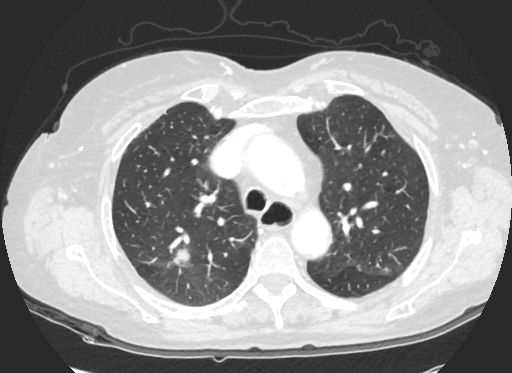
Thoracic CT, transverse slice, lung window.
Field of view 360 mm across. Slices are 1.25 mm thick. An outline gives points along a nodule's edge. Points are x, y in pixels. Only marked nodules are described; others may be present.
On this image: There is a solid nodule in the right lung, posteriorly, measuring about 13 x 12 mm. It is larger on the slices below. Its outline runs through 178,249 176,252 175,260 181,263 189,262 191,259 189,249 186,248.